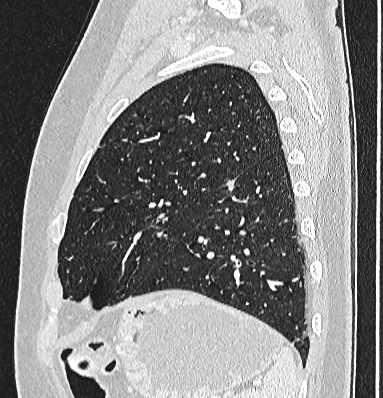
CT of the chest, contrast-enhanced, sagittal reformat, lung window.
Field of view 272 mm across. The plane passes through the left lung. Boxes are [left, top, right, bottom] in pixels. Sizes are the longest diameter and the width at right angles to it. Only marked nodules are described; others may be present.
This plane shows a solid nodule of about 7 mm in the left mid lung. It is of uniform soft-tissue density and hides the vessels within it. Its bounding box is [227, 180, 235, 189].